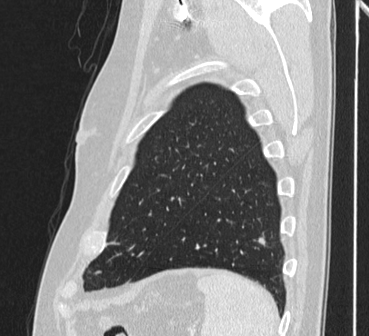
CT of the chest, contrast-enhanced, sagittal reconstruction, lung window settings.
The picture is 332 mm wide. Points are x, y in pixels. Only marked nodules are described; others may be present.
Description: There is a nodule in the lower lobe, posteriorly, measuring about 8 mm. Location on the image: (262, 240).
Summary: Lower lobe: nodule, 7 mm in average diameter.